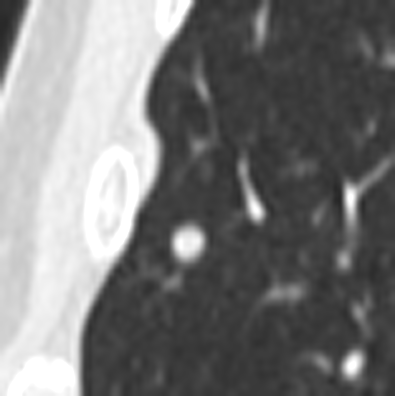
CT of the chest, targeted sagittal reformatted image, lung window settings.
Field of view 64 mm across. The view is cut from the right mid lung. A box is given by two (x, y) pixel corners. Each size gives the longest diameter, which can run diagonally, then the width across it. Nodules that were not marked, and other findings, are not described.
Findings: Pulmonary nodule in the right mid lung, about 7 mm. Location on the image: (172, 223)-(206, 265).
Impression: Right mid zone: pulmonary nodule, 7 mm.